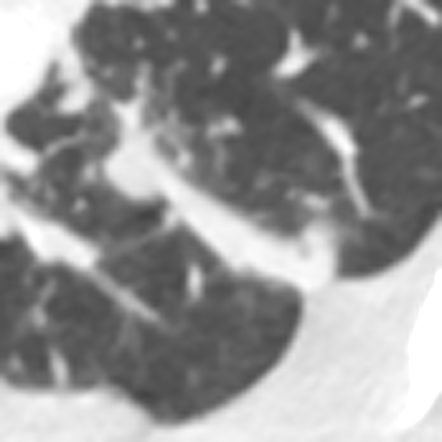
CT of the chest, series of four magnified axial images, cranial to caudal, lung window (level -600, width 1500 HU).
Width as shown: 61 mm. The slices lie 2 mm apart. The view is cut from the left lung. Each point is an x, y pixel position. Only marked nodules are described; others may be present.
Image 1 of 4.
This slice shows two pulmonary nodules. (1) 8 x 5 mm nodule in the left lung, at (132, 176). (2) Solid nodule, 7 x 4 mm, in the left lung, at (324, 245).
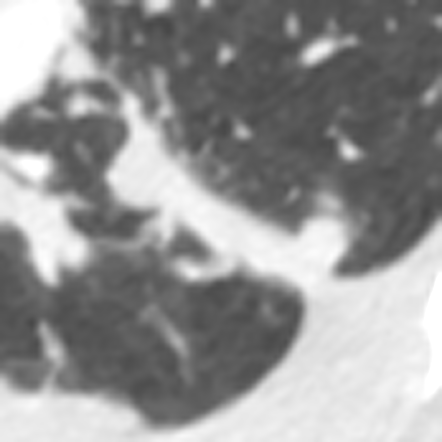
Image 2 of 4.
There is a solid nodule in the left lung, measuring about 7 mm. It is dense throughout, with no ground-glass part. It lies at (326, 240).
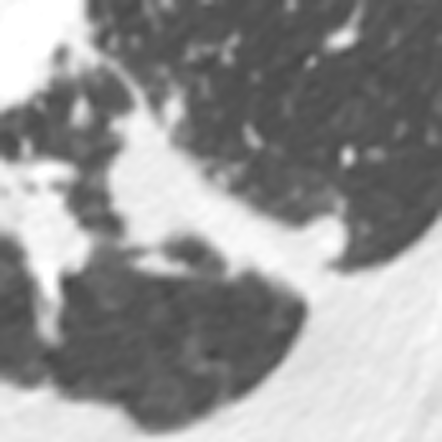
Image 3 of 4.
A solid nodule is seen in the left lung; it measures about 7 mm on this slice. It lies at (321, 245).
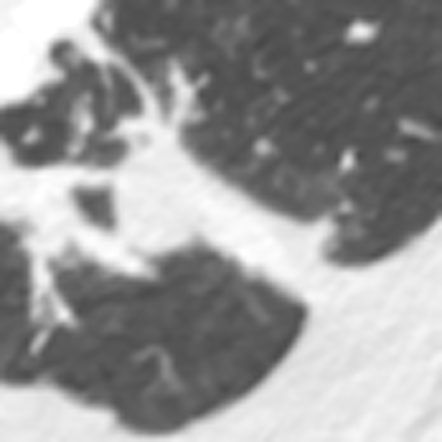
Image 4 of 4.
This slice shows a solid nodule of about 4 mm in the left lung. This slice passes near its lower edge. It lies at (327, 232).
IMPRESSION: These slices show multiple nodules in the left lung.